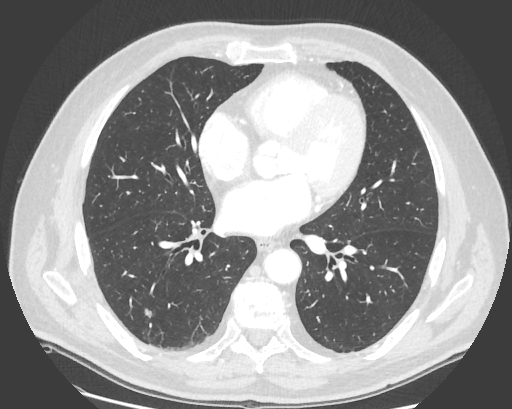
Chest CT with intravenous contrast, series of five axial images, cranial to caudal, lung window (level -600, width 1600 HU).
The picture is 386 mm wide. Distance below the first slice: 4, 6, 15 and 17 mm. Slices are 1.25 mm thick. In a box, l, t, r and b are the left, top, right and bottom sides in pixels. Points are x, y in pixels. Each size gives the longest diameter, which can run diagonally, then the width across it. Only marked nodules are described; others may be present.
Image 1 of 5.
Solid nodule in the right lung, posteriorly, about 9 x 6 mm. Position: l=144, t=308, r=152, b=318.
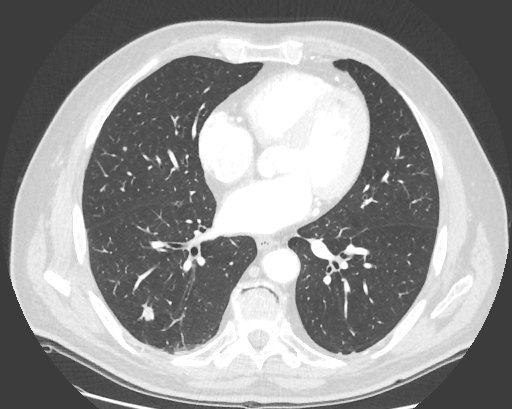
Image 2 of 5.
There are two pulmonary nodules on this slice. (1) 4 mm nodule in the right lung, surrounded by aerated lung, at (124, 148). (2) 14 x 10 mm solid nodule in the right lung, posteriorly, within l=142, t=304, r=154, b=320.
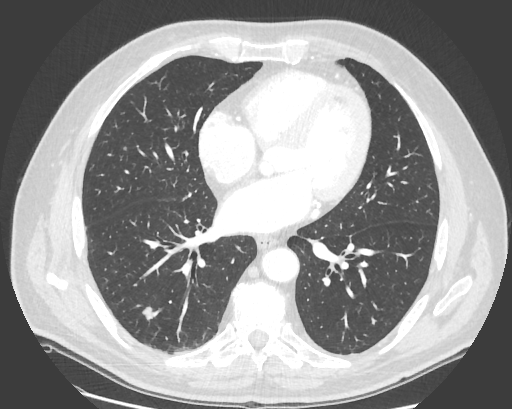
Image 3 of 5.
This slice shows two pulmonary nodules. (1) Nodule, 4 mm, in the right lung, at (125, 148). (2) Solid nodule, 11 x 10 mm, in the right lung, posteriorly, within l=142, t=307, r=154, b=320.
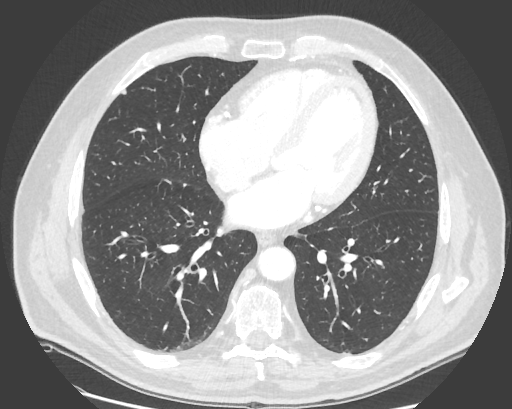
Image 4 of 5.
This slice shows a nodule of about 5 mm in the right lower zone, anterior, abutting the pleura. It lies within l=121, t=89, r=127, b=95.
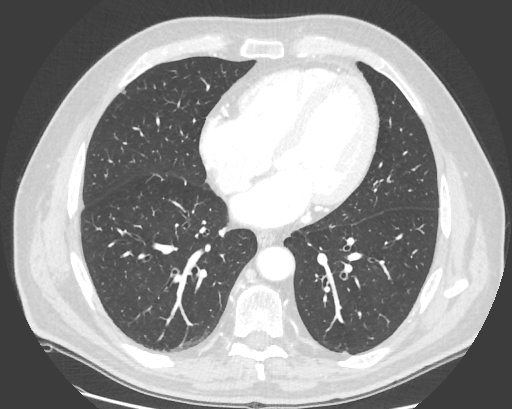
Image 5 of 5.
There is a nodule in the lower zone of the right lung, anteriorly, measuring about 4 mm. Location on the image: (124, 92).
IMPRESSION: These slices show multiple nodules in the right lung.